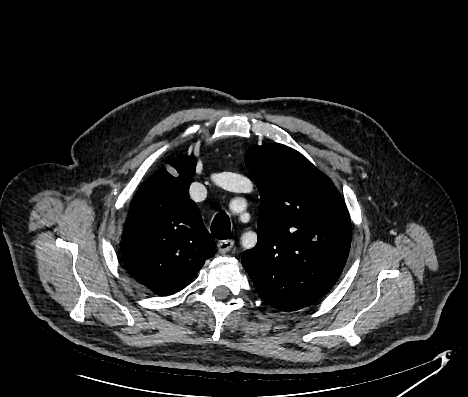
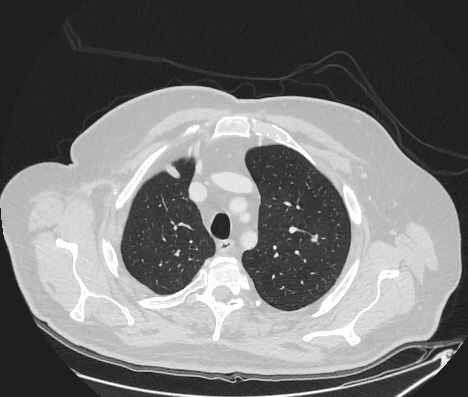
Thoracic CT, contrast-enhanced, axial slice, shown in a soft-tissue window and a lung window.
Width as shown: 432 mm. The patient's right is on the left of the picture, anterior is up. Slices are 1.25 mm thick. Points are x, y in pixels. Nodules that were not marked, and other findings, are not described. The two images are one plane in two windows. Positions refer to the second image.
- Findings: There is a solid nodule in the left upper lobe, away from the chest wall, measuring about 0.9 x 0.6 cm.
- Position: It lies at (315, 239).
- Impression: Solid nodule in the left upper lobe, 0.9 cm.